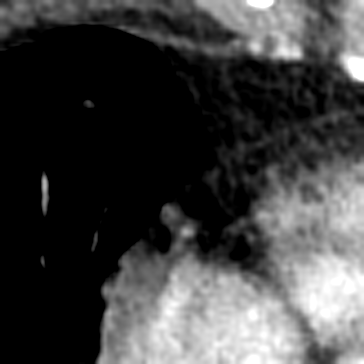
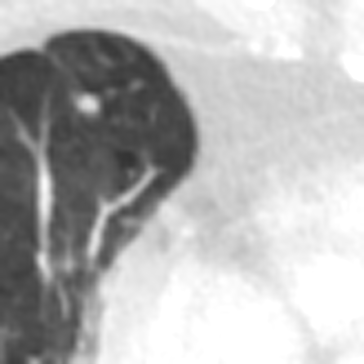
Chest CT, axial slice, magnified, mediastinal window, then lung window.
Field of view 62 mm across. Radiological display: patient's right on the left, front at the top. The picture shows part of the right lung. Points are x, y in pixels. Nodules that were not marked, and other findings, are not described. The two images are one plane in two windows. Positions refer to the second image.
Pulmonary nodule in the right lung, about 0.5 x 0.4 cm. It lies at (90, 104).